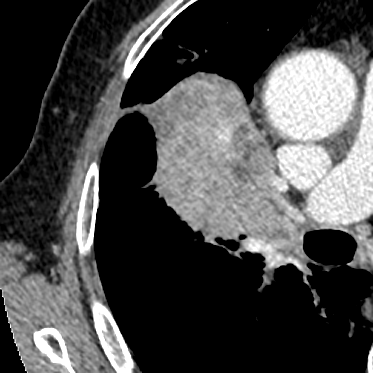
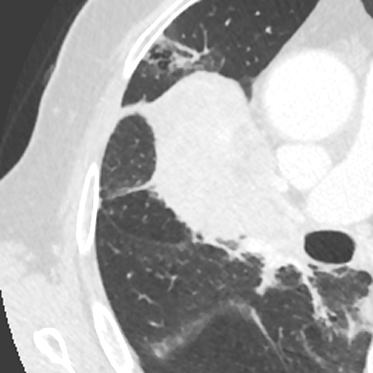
CT of the lungs, enlarged transverse slice, shown in a soft-tissue window and a lung window.
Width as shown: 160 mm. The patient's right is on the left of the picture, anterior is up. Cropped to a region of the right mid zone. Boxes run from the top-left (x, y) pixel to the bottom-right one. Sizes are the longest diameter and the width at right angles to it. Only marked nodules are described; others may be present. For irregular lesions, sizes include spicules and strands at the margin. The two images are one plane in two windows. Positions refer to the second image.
On this image: This slice shows an irregularly shaped solid mass of about 10.9 x 6.2 cm in the right mid zone, against the mediastinum or hilum. It is of soft-tissue attenuation, about 90 HU. Its bounding box is (118, 69) to (312, 292).
Impression: Solid mass in the mid zone of the right lung, 10.9 cm.